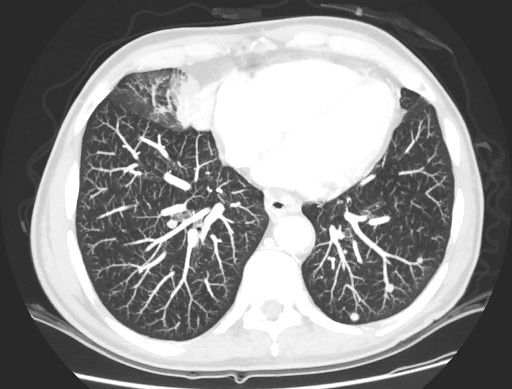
CT of the chest, axial maximum intensity projection, 9 mm slab, lung window settings.
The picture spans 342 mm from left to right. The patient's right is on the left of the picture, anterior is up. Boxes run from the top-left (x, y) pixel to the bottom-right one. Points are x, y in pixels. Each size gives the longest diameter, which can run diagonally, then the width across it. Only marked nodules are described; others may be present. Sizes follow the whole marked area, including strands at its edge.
This projection shows at least four lesions. (1) Irregular mass or group of merging nodules, 40 x 35 mm, in the right lung, anteriorly, within (178, 73) to (219, 129). (2) 6 mm nodule in the left lower zone, posteriorly, within (351, 314) to (358, 321). (3) 6 mm solid nodule in the left lower lung, posteriorly, within (386, 285) to (394, 292). (4) 3 mm nodule in the lower zone of the left lung, posteriorly, at (420, 260).